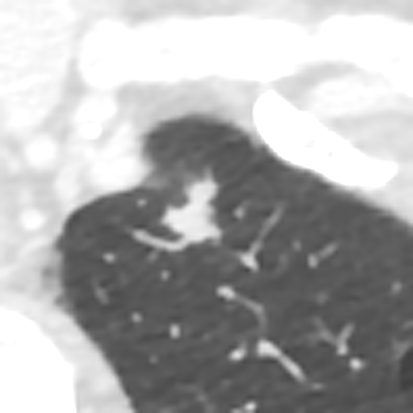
Thoracic CT, magnified axial image, lung window (level -600, width 1600 HU).
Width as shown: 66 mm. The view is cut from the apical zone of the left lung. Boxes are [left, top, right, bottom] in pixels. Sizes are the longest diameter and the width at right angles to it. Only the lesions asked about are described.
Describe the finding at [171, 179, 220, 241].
Solid nodule in the left apical zone, close to the pleura, about 11 by 9 mm. It is of uniform soft-tissue density and hides the vessels within it.